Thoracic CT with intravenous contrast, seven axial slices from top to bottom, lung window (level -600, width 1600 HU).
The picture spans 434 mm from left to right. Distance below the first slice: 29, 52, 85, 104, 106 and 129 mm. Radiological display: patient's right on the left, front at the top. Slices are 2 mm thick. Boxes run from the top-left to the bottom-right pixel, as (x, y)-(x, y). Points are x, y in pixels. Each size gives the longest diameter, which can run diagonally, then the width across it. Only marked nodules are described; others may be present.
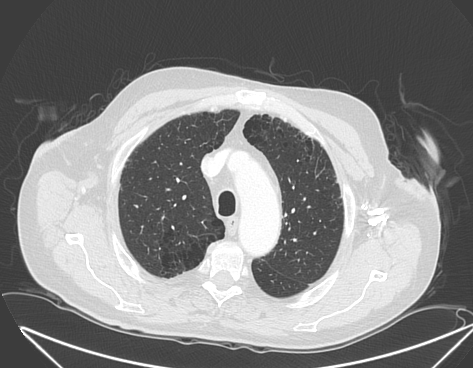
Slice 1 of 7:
No marked nodule on this slice.
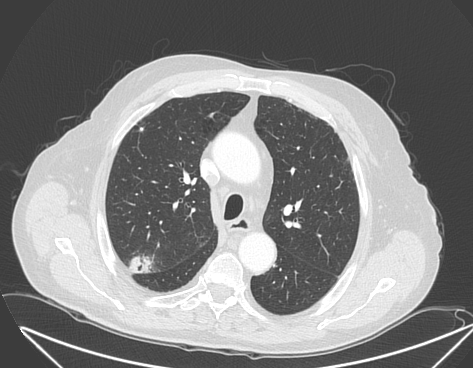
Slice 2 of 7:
An oval nodule is seen in the right upper lung, posterior; it measures about 29 x 18 mm on this slice. Location on the image: (129, 257)-(159, 273).
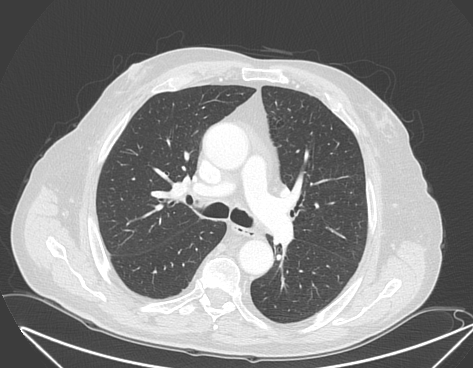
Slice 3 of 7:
No marked nodule on this slice.
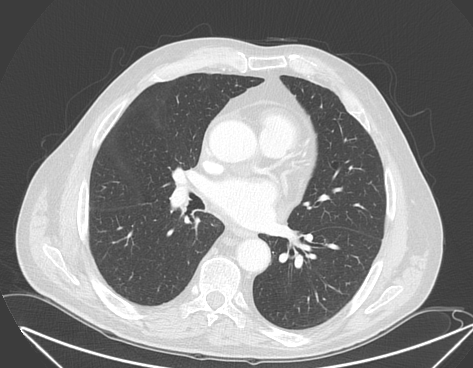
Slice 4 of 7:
No nodule is marked on this slice.
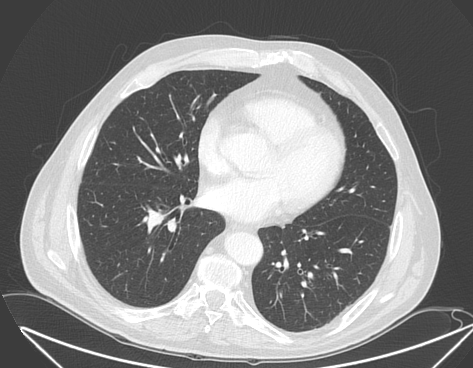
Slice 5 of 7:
A nodule is seen in the lower zone of the right lung, anterior; it measures about 3 mm on this slice. It is larger on the slices below. It lies at (192, 84).
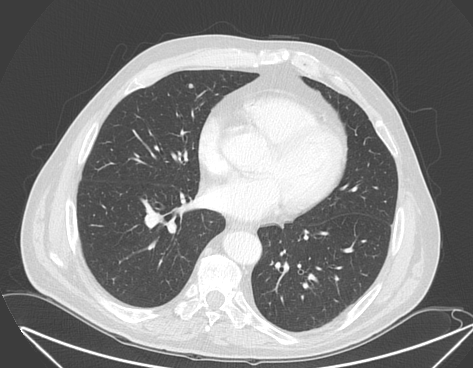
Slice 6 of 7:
There is a nodule in the lower zone of the right lung, anteriorly, measuring about 5 mm. Location on the image: (191, 86).
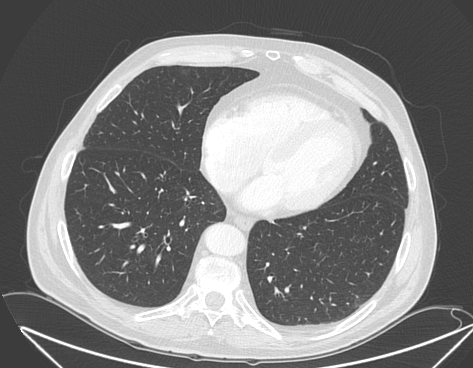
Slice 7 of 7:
No nodule is marked on this slice.
Conclusion: Two nodules are seen on these slices in the right lung.